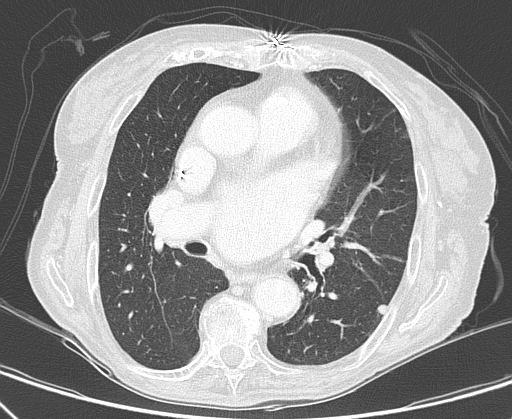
CT of the chest, transverse slice, lung window.
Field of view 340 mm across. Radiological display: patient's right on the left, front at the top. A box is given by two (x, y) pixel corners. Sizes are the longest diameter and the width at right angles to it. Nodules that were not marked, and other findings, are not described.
There is a solid nodule in the mid zone of the left lung, posteriorly, in contact with the chest wall pleura, measuring about 0.8 x 0.7 cm. It is of uniform soft-tissue density and hides the vessels within it. Position: (377, 305)-(388, 315).